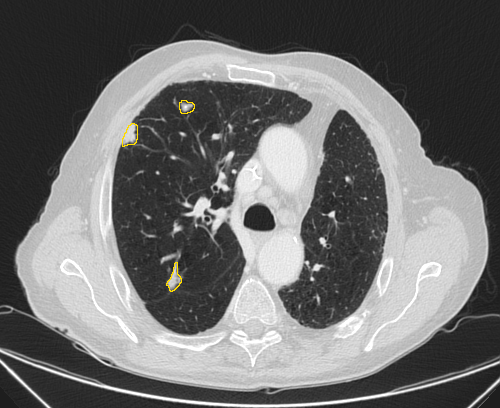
Thoracic CT, contrast-enhanced, axial image at the level of the upper lung zones, lung window.
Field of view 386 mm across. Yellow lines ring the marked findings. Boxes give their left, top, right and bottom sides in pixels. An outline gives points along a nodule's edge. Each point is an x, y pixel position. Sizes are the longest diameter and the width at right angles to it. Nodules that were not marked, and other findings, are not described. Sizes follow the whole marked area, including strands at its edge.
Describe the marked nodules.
This slice shows three pulmonary nodules. (1) Solid nodule, 1.8 x 1.0 cm, in the right upper lobe, anteriorly, in contact with the chest wall pleura, within left=123, top=124, right=136, bottom=145. (2) 2.2 x 1.0 cm solid nodule in the upper zone of the right lung, posterior, surrounded by aerated lung, outline (176, 263) (172, 277) (167, 284) (169, 285) (171, 290) (180, 281) (179, 277) (176, 274). (3) Nodule, 1.1 x 0.9 cm, in the right upper lobe, anteriorly, within left=180, top=101, right=193, bottom=112.